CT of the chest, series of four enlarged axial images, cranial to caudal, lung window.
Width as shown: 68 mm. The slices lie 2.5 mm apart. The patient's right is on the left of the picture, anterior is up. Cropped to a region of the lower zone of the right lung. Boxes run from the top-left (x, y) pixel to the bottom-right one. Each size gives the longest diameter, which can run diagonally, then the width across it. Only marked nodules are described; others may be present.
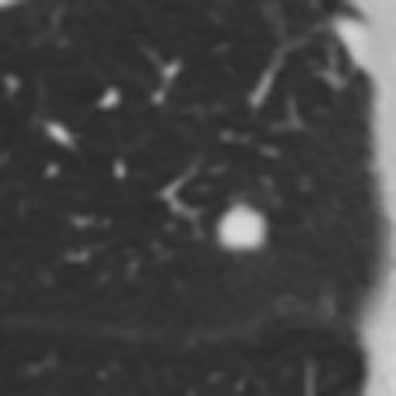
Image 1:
This slice shows a solid pulmonary nodule of about 0.6 x 0.6 cm in the right lower lung. This slice passes near its upper edge. Location on the image: (224, 215) to (257, 242).
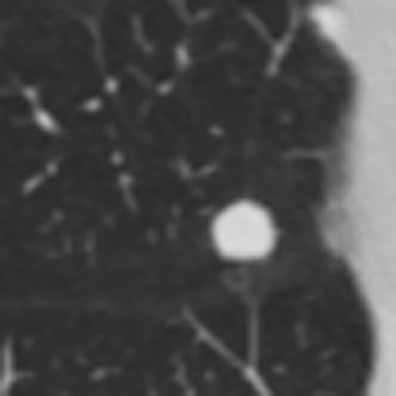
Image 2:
There is a rounded solid pulmonary nodule in the lower zone of the right lung, measuring about 1.0 x 0.9 cm. It is dense throughout, with no ground-glass part. Location on the image: (216, 205) to (271, 252).
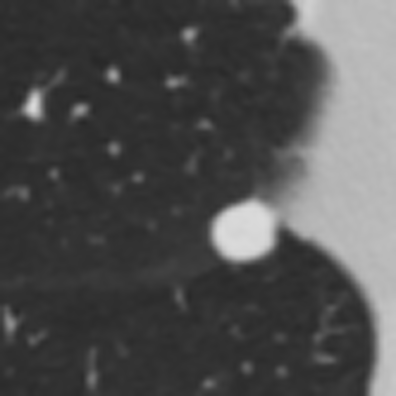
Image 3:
This slice shows a round solid pulmonary nodule of about 1.0 x 0.9 cm in the right lower zone. Its bounding box is (215, 205) to (271, 257).
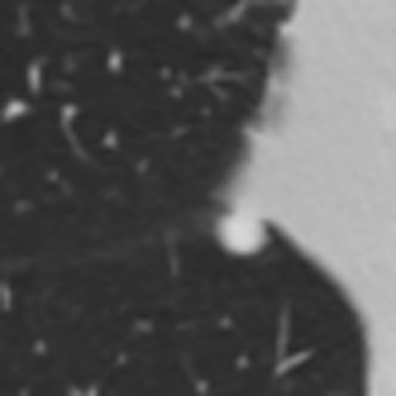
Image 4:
A solid pulmonary nodule is seen in the right lower lung; it measures about 0.7 x 0.7 cm on this slice. This slice passes near its lower edge. It lies within (229, 212) to (266, 252).
IMPRESSION: Solid pulmonary nodule in the right lower zone. It measures 1.0 x 0.9 cm on its widest slice and 10 mm from top to bottom, volume about 470 mm³.